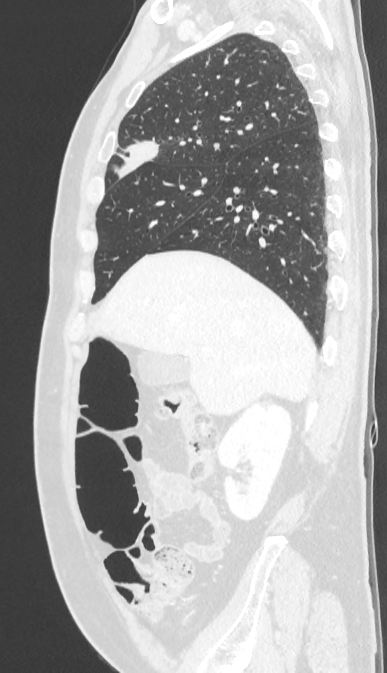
CT of the lungs with intravenous contrast, sagittal reconstruction, lung window.
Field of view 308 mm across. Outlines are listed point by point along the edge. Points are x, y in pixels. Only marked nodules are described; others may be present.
FINDINGS: Solid mass in the lung, anteriorly, about 43 by 23 mm. Its outline runs through 159,145 155,141 134,141 133,144 126,146 123,153 118,154 124,160 124,165 114,168 117,178 122,178 139,165 157,157.
Conclusion: Solid mass in the lung, 43 mm.